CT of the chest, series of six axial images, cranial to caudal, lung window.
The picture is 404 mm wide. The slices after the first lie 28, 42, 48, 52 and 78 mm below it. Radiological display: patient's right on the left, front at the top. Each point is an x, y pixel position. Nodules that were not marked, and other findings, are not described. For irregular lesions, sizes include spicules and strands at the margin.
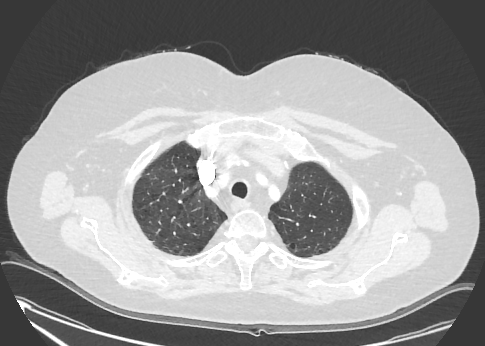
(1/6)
No marked nodule on this slice.
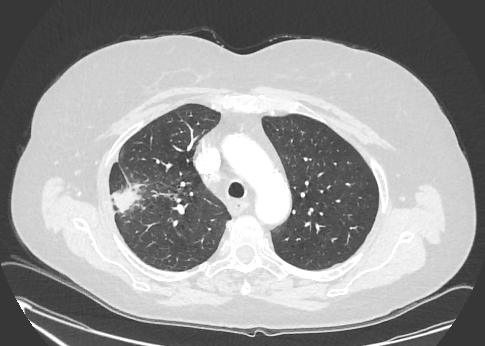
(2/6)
A solid mass is seen in the right upper lobe; it measures about 25 by 21 mm on this slice. Location on the image: (124, 200).
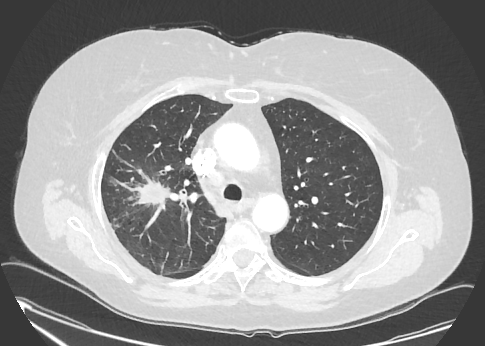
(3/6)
About 40 by 34 mm here. It is dense throughout, with no ground-glass part. It lies at (154, 193).
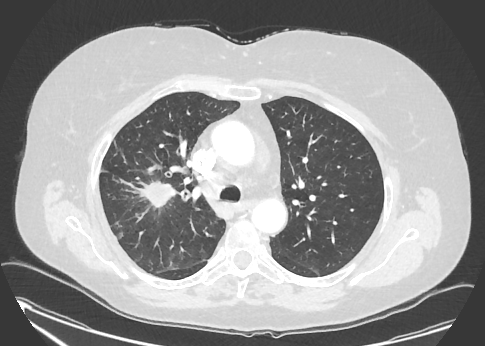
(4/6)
About 28 by 20 mm here. Location on the image: (157, 193).
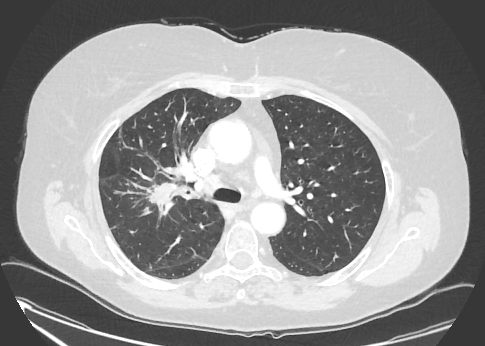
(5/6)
About 28 by 18 mm here. Position: (160, 197).
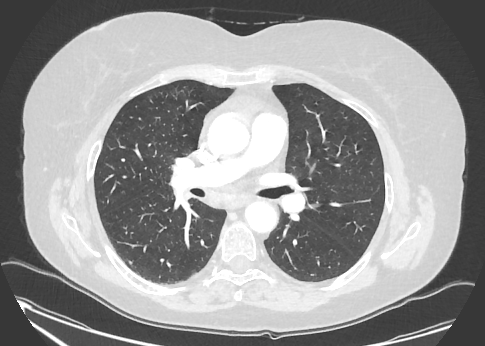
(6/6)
No nodule is recorded at this level.
IMPRESSION: Solid mass in the right upper lobe. It has a volume of about 12 mL and a craniocaudal extent of 39 mm.